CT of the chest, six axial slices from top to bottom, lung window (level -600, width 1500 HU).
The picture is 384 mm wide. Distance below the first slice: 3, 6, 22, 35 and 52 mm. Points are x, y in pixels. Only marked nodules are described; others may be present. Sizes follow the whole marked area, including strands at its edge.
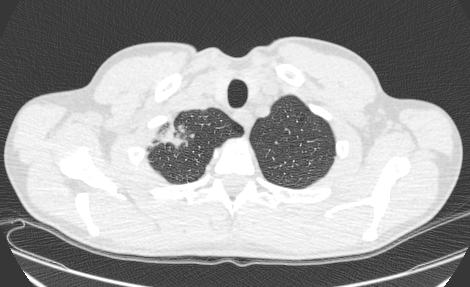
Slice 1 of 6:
A solid nodule is seen in the right lung; it measures about 20 x 17 mm on this slice. It lies at (168, 137).
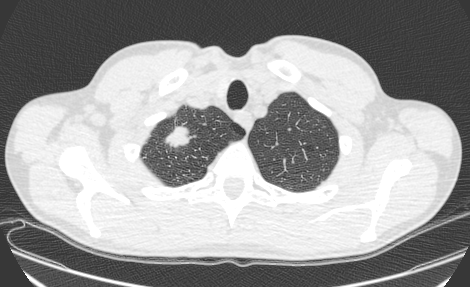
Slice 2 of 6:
Solid nodule in the right lung, about 22 x 17 mm. Location on the image: (180, 137).
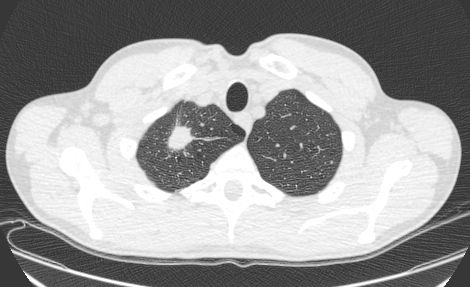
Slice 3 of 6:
There is a solid nodule in the right lung, measuring about 25 x 19 mm. It is dense throughout, with no ground-glass part. Location on the image: (181, 137).
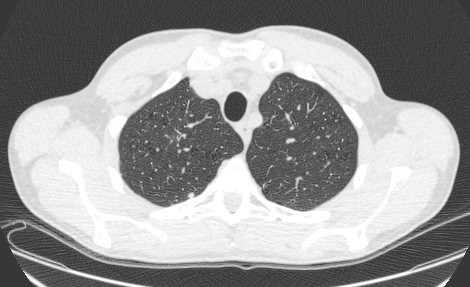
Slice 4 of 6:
A solid nodule is seen in the right lung, posteriorly; it measures about 6 mm on this slice. Position: (192, 195).
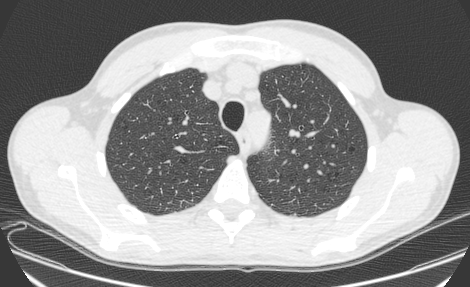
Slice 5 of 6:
No nodule is marked on this slice.
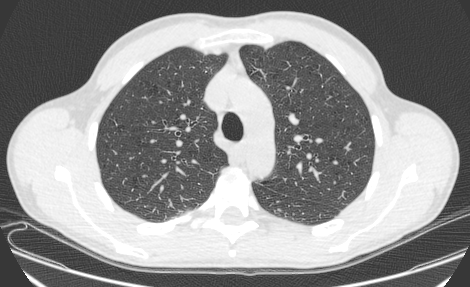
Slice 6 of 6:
No marked nodule on this slice.
Summary: These slices show two nodules in the right lung.